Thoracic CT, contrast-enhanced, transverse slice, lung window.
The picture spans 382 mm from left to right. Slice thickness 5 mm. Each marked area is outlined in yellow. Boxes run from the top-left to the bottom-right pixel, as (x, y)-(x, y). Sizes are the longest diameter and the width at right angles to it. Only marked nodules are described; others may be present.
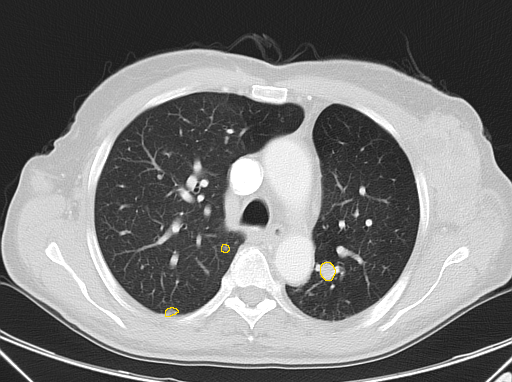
- Findings: There are three pulmonary nodules on this slice. (1) 0.9 x 0.5 cm nodule in the right lung, posterior, against the costal pleura, within (166, 308)-(177, 315). (2) 0.5 x 0.5 cm nodule in the right lung, within (222, 245)-(228, 251). (3) 1.3 x 1.0 cm solid nodule in the left upper zone, posterior, within (321, 263)-(334, 279).
- Impression: Three pulmonary nodules in both lungs, the largest 1.3 cm on this slice.